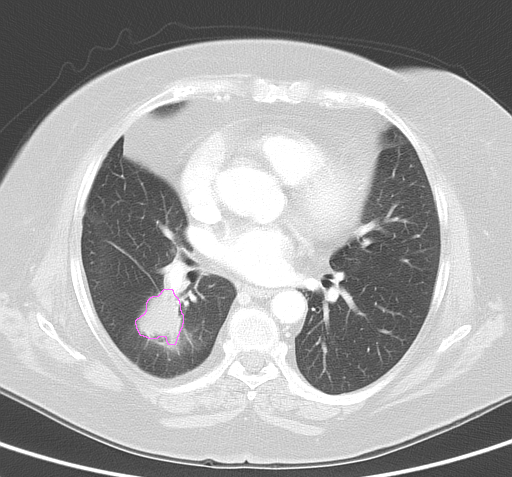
CT of the chest, contrast-enhanced, axial slice, lung window (level -600, width 1600 HU).
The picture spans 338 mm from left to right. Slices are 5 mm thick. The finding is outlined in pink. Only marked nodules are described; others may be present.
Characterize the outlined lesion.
Solid mass in the right mid zone, posteriorly, against the mediastinum or hilum, about 36 by 31 mm.
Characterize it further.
It is of uniform soft-tissue density and hides the vessels within it.